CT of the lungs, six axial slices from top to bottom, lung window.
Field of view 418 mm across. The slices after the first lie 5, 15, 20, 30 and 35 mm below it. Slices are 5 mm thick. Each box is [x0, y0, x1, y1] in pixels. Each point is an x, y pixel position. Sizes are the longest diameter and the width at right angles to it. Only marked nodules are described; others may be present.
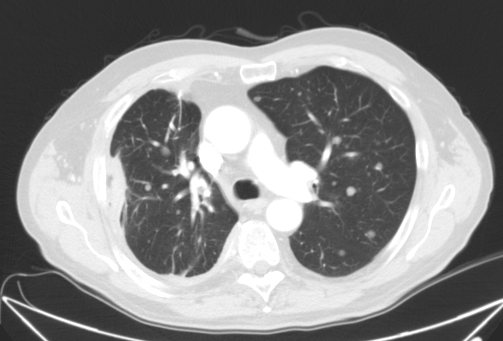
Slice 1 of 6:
Ten nodules are seen on this slice. (1) Pulmonary nodule, 7 mm, in the right lung, surrounded by aerated lung, within [144, 184, 151, 190]. (2) 9 mm pulmonary nodule in the right lung, within [161, 147, 171, 156]. (3) Pulmonary nodule, 4 mm, in the right lung, away from the chest wall, at (178, 213). (4) 7 by 5 mm pulmonary nodule, anterior, within [253, 97, 260, 102]. (5) Pulmonary nodule, 5 mm, in the left upper zone, away from the chest wall, at (334, 183). (6) 7 mm pulmonary nodule in the left upper zone, surrounded by aerated lung, within [333, 136, 340, 144]. (7) 6 mm pulmonary nodule in the left upper lung, posteriorly, surrounded by aerated lung, within [339, 250, 345, 255]. (8) 9 mm pulmonary nodule in the left upper zone, away from the chest wall, within [346, 187, 356, 195]. (9) Pulmonary nodule, 8 by 6 mm, in the upper zone of the left lung, posterior, within [367, 229, 373, 237]. (10) 7 by 5 mm pulmonary nodule in the left upper lung, surrounded by aerated lung, within [375, 162, 381, 169].
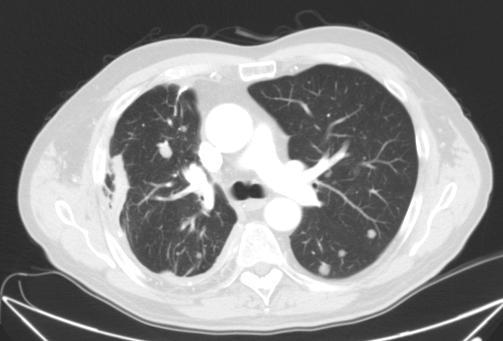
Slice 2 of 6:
This slice shows nine pulmonary nodules. (1) Pulmonary nodule, 13 by 10 mm, in the right lung, surrounded by aerated lung, within [160, 144, 172, 159]. (2) 2 mm pulmonary nodule in the right lung, posterior, at (178, 254). (3) Pulmonary nodule, 6 mm, in the right lung, anteriorly, away from the chest wall, within [181, 126, 187, 132]. (4) Pulmonary nodule, 5 mm, in the right lung, posteriorly, within [196, 254, 202, 258]. (5) Pulmonary nodule, 10 by 10 mm, in the left lung, posterior, subpleural, within [320, 265, 331, 276]. (6) Pulmonary nodule, 7 mm, in the left upper lung, posterior, surrounded by aerated lung, within [339, 250, 346, 256]. (7) Pulmonary nodule, 4 mm, in the left lung, surrounded by aerated lung, at (365, 137). (8) Pulmonary nodule, 5 mm, in the left lung, away from the chest wall, at (365, 157). (9) Pulmonary nodule, 8 mm, in the left upper lung, posterior, within [368, 230, 376, 238].
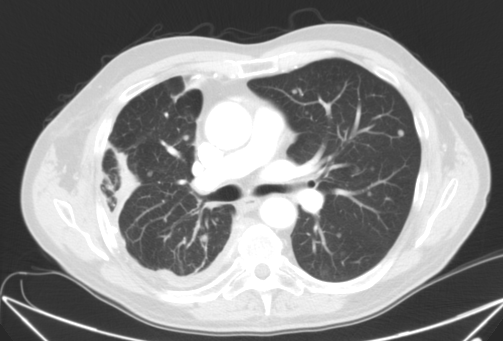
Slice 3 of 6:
This slice shows ten pulmonary nodules. (1) Pulmonary nodule, 6 by 4 mm, in the right lung, at (150, 174). (2) Pulmonary nodule, 6 mm, in the right lung, within [183, 135, 189, 140]. (3) Pulmonary nodule, 8 mm, in the right lung, posteriorly, surrounded by aerated lung, within [200, 233, 207, 242]. (4) Pulmonary nodule, 5 mm, in the left lung, anteriorly, surrounded by aerated lung, at (294, 92). (5) 5 by 3 mm pulmonary nodule in the left lung, posterior, away from the chest wall, at (332, 227). (6) 3 mm pulmonary nodule in the left lung, posteriorly, surrounded by aerated lung, at (339, 229). (7) 5 mm pulmonary nodule in the left lung, posterior, surrounded by aerated lung, at (339, 236). (8) 4 mm pulmonary nodule in the left lung, surrounded by aerated lung, at (369, 193). (9) Pulmonary nodule, 4 mm, in the left lung, away from the chest wall, at (372, 168). (10) Pulmonary nodule, 6 mm, in the mid zone of the left lung, peripheral, at (400, 133).
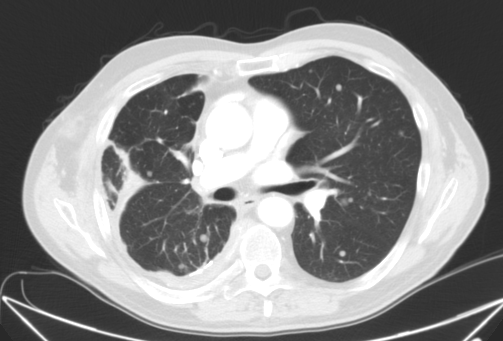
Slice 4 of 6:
This slice shows eight pulmonary nodules. (1) Pulmonary nodule, 6 mm, in the right lung, within [147, 170, 153, 176]. (2) Pulmonary nodule, 6 mm, in the right lung, posterior, close to the pleura, within [178, 264, 184, 269]. (3) 8 mm pulmonary nodule in the right lung, posteriorly, surrounded by aerated lung, within [199, 233, 206, 242]. (4) Pulmonary nodule, 3 mm, in the left mid lung, anterior, peripheral, at (310, 71). (5) 7 mm pulmonary nodule in the mid zone of the left lung, anterior, surrounded by aerated lung, within [336, 84, 342, 91]. (6) Pulmonary nodule, 7 by 5 mm, in the mid zone of the left lung, posteriorly, surrounded by aerated lung, within [339, 250, 346, 256]. (7) Pulmonary nodule, 3 mm, in the left mid lung, surrounded by aerated lung, at (351, 200). (8) Pulmonary nodule, 6 mm, in the mid zone of the left lung, subpleural, within [398, 131, 404, 137].
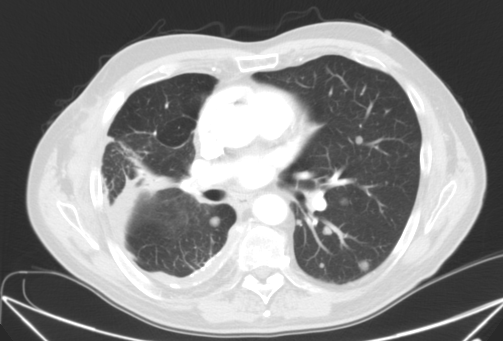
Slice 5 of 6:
There are seven pulmonary nodules on this slice. (1) Pulmonary nodule, 11 by 9 mm, in the right lung, posterior, surrounded by aerated lung, within [210, 215, 221, 227]. (2) Pulmonary nodule, 5 mm, in the mid zone of the left lung, posterior, against the mediastinum or hilum, at (298, 221). (3) Pulmonary nodule, 4 mm, in the mid zone of the left lung, posteriorly, subpleural, at (321, 266). (4) 9 mm pulmonary nodule in the left mid lung, posteriorly, away from the chest wall, within [323, 226, 332, 235]. (5) Pulmonary nodule, 7 mm, in the left mid zone, within [341, 199, 348, 205]. (6) Pulmonary nodule, 7 by 5 mm, in the left mid zone, surrounded by aerated lung, at (359, 140). (7) Pulmonary nodule, 9 mm, in the left mid lung, posterior, within [359, 261, 369, 270].
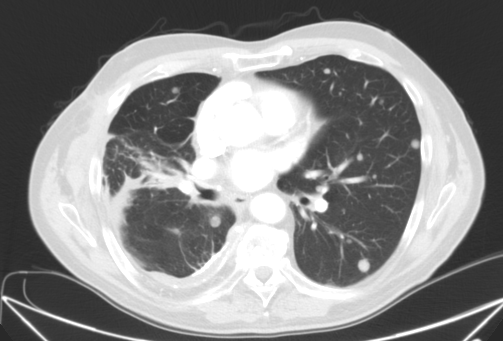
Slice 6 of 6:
Ten nodules are seen on this slice. (1) Pulmonary nodule, 6 by 4 mm, in the right lung, anteriorly, within [172, 88, 178, 92]. (2) 10 by 8 mm pulmonary nodule in the right lung, posterior, surrounded by aerated lung, within [211, 216, 220, 227]. (3) 6 mm pulmonary nodule in the left mid lung, anteriorly, within [324, 68, 330, 73]. (4) 3 mm pulmonary nodule in the left mid zone, anteriorly, away from the chest wall, at (340, 93). (5) Pulmonary nodule, 5 mm, in the left mid lung, posterior, away from the chest wall, at (349, 241). (6) Pulmonary nodule, 7 mm, in the mid zone of the left lung, surrounded by aerated lung, within [357, 154, 363, 161]. (7) Pulmonary nodule, 14 by 11 mm, in the left mid zone, posterior, peripheral, within [357, 258, 370, 273]. (8) Pulmonary nodule, 4 mm, in the left mid zone, away from the chest wall, at (375, 175). (9) 6 mm pulmonary nodule in the left mid zone, anterior, away from the chest wall, at (381, 102). (10) Pulmonary nodule, 10 by 8 mm, in the mid zone of the left lung, in contact with the chest wall pleura, within [410, 140, 419, 150].
Conclusion: Multiple pulmonary nodules in both lungs.